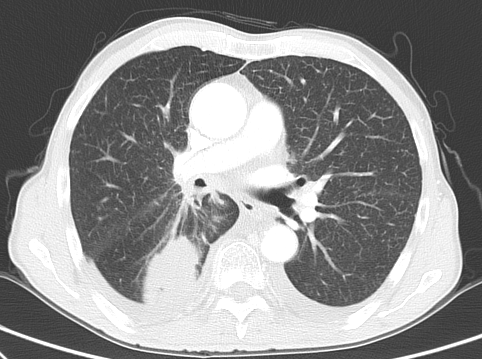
Chest CT, contrast-enhanced, axial slice, lung window.
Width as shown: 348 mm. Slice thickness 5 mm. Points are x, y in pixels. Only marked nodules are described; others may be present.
A solid mass is seen in the right mid zone, posterior; it measures about 60 x 38 mm on this slice. Location on the image: (171, 277).